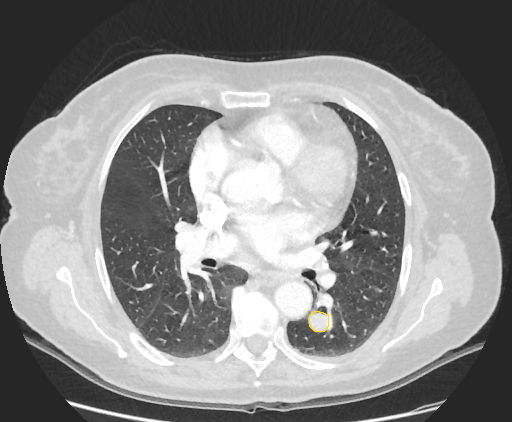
CT of the lungs, axial image at the level of the middle lung zones, lung window settings.
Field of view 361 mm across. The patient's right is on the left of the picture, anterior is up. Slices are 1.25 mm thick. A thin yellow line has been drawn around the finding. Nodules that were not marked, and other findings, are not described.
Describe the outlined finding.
There is a rounded nodule in the mid zone of the left lung, posteriorly, measuring about 14 by 14 mm.